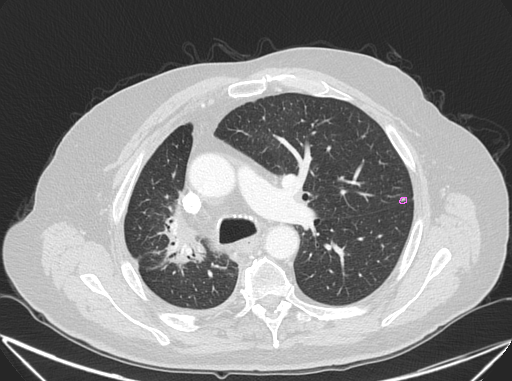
Chest CT with intravenous contrast, transverse slice, lung window (level -500, width 1500 HU).
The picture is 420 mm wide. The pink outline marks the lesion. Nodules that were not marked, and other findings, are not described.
- Findings: A nodule is seen in the left upper lobe, close to the pleura; it measures about 0.5 x 0.4 cm on this slice.